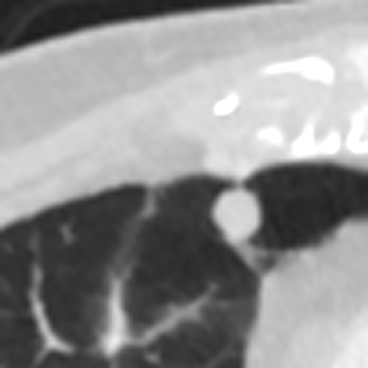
Thoracic CT, transverse slice, magnified, lung window (level -450, width 1500 HU).
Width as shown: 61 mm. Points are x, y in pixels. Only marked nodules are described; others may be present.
On this image: There is a solid nodule in the lung, measuring about 8 mm. It is of uniform soft-tissue density and hides the vessels within it. Position: (239, 214).
IMPRESSION: Solid nodule in the lung, 8 mm.